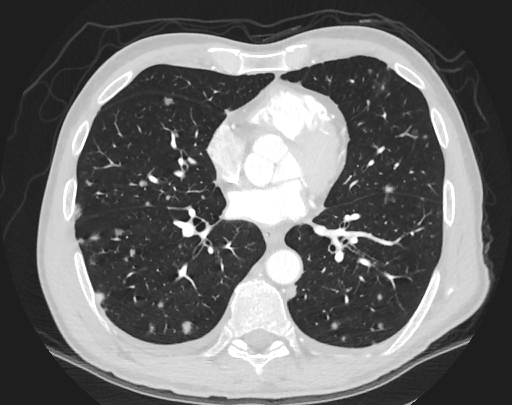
Chest CT, contrast-enhanced, axial image, lung window settings.
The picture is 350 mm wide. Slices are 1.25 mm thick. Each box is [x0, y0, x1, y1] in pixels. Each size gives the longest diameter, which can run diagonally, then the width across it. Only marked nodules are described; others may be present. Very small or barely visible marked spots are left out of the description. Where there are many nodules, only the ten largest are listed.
This slice shows many nodules. (1) Nodule, 13 by 6 mm, in the right lung, abutting the pleura, within [75, 204, 81, 222]. (2) Nodule, 6 by 4 mm, in the lower zone of the right lung, within [90, 233, 99, 239]. (3) Nodule, 10 by 6 mm, in the right lung, posterior, within [96, 291, 105, 305]. (4) 6 mm nodule in the right lung, away from the chest wall, within [115, 229, 124, 236]. (5) 6 by 4 mm nodule in the right lung, surrounded by aerated lung, within [129, 249, 135, 257]. (6) Nodule, 6 mm, in the right lung, within [140, 181, 147, 187]. (7) 7 mm nodule in the right lung, anterior, within [165, 97, 173, 105]. (8) Nodule, 10 by 8 mm, in the right lung, posteriorly, peripheral, within [182, 322, 192, 335]. (9) Nodule, 5 mm, in the lower zone of the left lung, posteriorly, within [331, 323, 337, 329]. (10) 7 mm nodule in the left lower lung, within [385, 184, 395, 193].